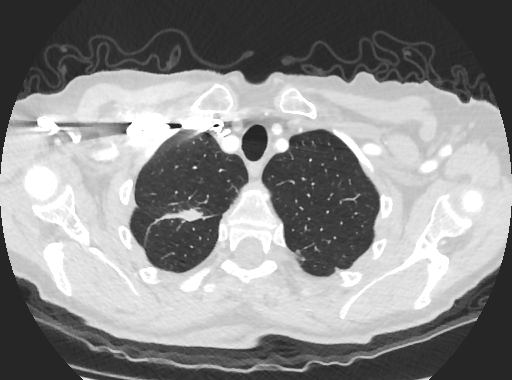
Chest CT, axial image, lung window settings.
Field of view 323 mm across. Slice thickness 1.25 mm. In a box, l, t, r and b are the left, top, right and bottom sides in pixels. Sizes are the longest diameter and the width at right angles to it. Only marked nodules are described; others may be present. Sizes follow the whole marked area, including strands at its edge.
An elongated, band-like lesion is seen in the upper zone of the right lung; it measures about 3.0 x 0.8 cm on this slice. It is larger on the slices below. Position: l=155, t=209, r=201, b=222.